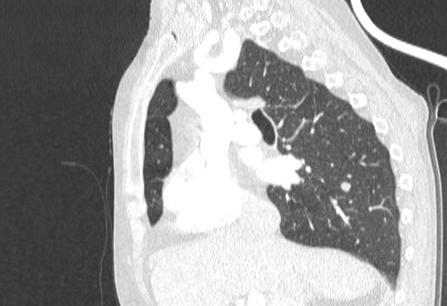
Chest CT, contrast-enhanced, sagittal reconstruction, lung window.
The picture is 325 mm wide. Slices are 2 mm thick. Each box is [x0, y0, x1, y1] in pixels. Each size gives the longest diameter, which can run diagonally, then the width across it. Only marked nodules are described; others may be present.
FINDINGS: This plane shows a round solid nodule of about 8 mm in the lower lobe, posterior. Its bounding box is [341, 182, 351, 192].
Summary: Solid nodule in the lower lobe, 8 mm.